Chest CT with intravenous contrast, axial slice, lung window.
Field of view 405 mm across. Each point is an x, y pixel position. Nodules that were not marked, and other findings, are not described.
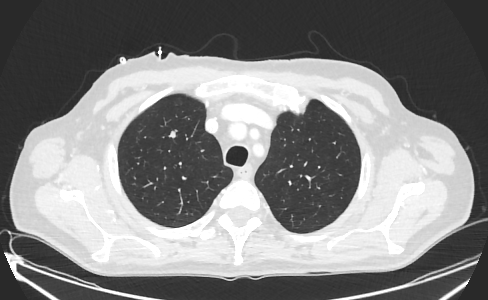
On this image: There is a solid lung nodule in the right upper lobe, surrounded by aerated lung, measuring about 7 mm. It lies at (173, 135).
Impression: Right upper lobe: solid lung nodule, 7 mm.